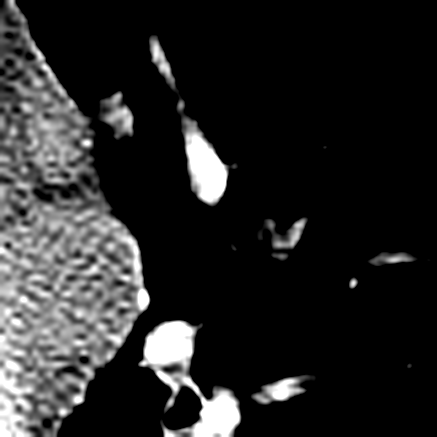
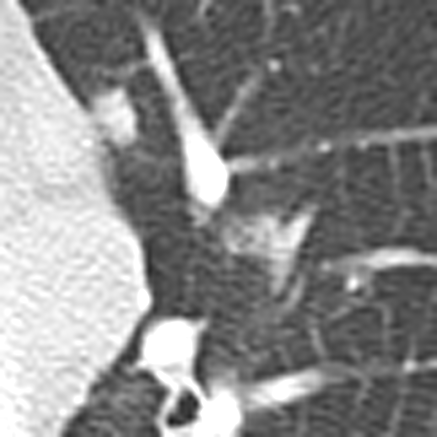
Chest CT, enlarged axial slice, shown in a soft-tissue window and a lung window.
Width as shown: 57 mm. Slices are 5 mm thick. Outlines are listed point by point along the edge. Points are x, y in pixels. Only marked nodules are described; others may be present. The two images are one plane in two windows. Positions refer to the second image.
{"findings": "This slice shows a solid nodule of about 7 by 5 mm in the lung.", "position": "Its outline runs through (111, 92) (97, 107) (103, 132) (115, 144) (132, 144) (139, 116) (122, 93).", "impression": "Solid nodule in the lung, 7 mm."}